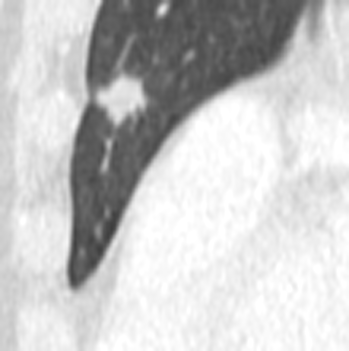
Thoracic CT, enlarged sagittal reformat, lung window settings.
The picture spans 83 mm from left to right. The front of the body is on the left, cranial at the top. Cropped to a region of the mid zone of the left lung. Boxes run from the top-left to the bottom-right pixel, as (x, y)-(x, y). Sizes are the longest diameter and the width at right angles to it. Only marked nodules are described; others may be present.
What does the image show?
This plane shows a solid pulmonary nodule of about 13 by 12 mm in the left mid zone.
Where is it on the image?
Position: (94, 72)-(147, 122).